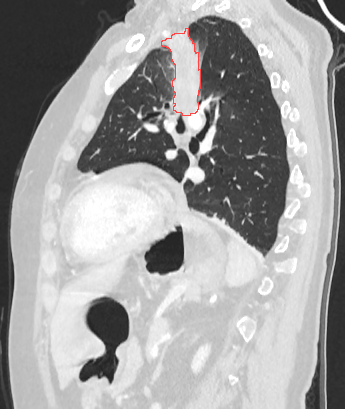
CT of the chest, sagittal reformatted image, lung window.
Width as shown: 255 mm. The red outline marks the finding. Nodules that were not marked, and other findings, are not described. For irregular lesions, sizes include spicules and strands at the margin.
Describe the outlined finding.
There is a solid mass in the lung, measuring about 6.3 x 2.9 cm.
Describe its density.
It is dense throughout, with no ground-glass part.